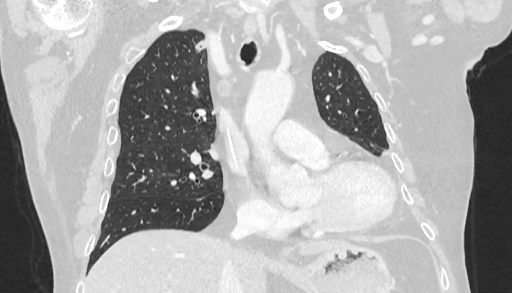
Thoracic CT, coronal reformat, lung window (level -500, width 1500 HU).
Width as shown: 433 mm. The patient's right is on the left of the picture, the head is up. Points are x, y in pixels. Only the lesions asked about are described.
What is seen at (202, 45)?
Solid nodule in the right apical lung, about 0.8 x 0.7 cm.